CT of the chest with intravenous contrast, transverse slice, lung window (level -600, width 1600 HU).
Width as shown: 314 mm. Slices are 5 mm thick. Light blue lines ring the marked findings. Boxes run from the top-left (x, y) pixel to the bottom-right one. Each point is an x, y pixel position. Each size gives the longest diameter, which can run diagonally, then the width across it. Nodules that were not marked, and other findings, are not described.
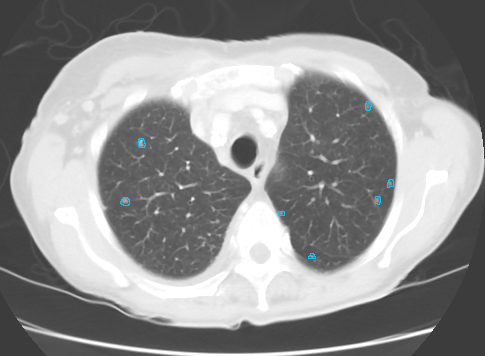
There are seven pulmonary nodules on this slice. (1) 0.5 x 0.4 cm nodule in the right upper lung, within (121, 198) to (128, 204). (2) Nodule, 0.5 x 0.4 cm, in the upper zone of the right lung, anteriorly, away from the chest wall, at (141, 143). (3) 0.3 x 0.3 cm nodule in the left upper zone, against the mediastinum or hilum, at (280, 213). (4) Nodule, 0.4 x 0.2 cm, in the left upper zone, posterior, subpleural, at (312, 256). (5) Nodule, 0.4 x 0.3 cm, in the left upper zone, anterior, abutting the pleura, at (368, 105). (6) Nodule, 0.4 x 0.3 cm, in the upper zone of the left lung, subpleural, at (377, 198). (7) Nodule, 0.4 x 0.3 cm, in the left upper zone, against the costal pleura, at (390, 183).